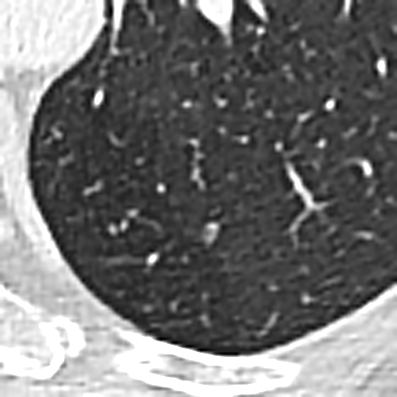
Thoracic CT, magnified axial slice, lung window settings.
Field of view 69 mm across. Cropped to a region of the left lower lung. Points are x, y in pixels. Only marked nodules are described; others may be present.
Findings: A pulmonary nodule is seen in the left lower zone, surrounded by aerated lung; it measures about 0.4 x 0.3 cm on this slice. Position: (209, 235).
IMPRESSION: Pulmonary nodule in the left lower lung, mean diameter 0.3 cm.